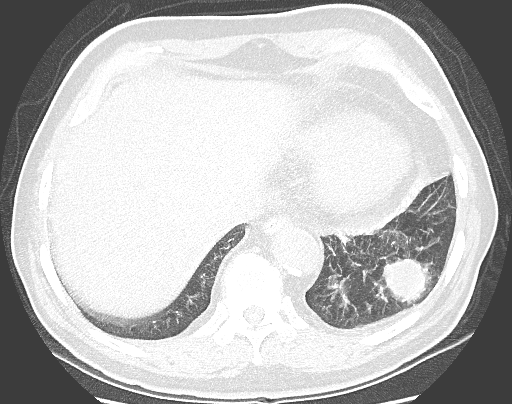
Thoracic CT, axial MIP over 8 mm, lung window (level -600, width 1600 HU).
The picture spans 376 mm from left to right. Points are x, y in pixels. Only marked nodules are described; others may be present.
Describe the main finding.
This projection shows a solid mass of about 38 by 36 mm in the basal zone of the left lung.
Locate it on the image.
Location on the image: (406, 279).